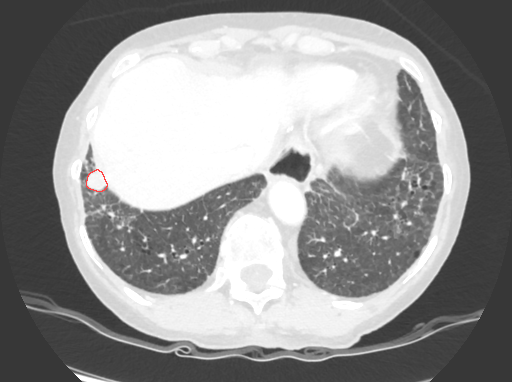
Thoracic CT, transverse slice, lung window (level -600, width 1500 HU).
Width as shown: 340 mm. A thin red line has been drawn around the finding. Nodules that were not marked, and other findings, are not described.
FINDINGS: There is a rounded solid nodule in the right basal zone, measuring about 14 by 13 mm.
Summary: Solid nodule in the right basal zone, 14 mm.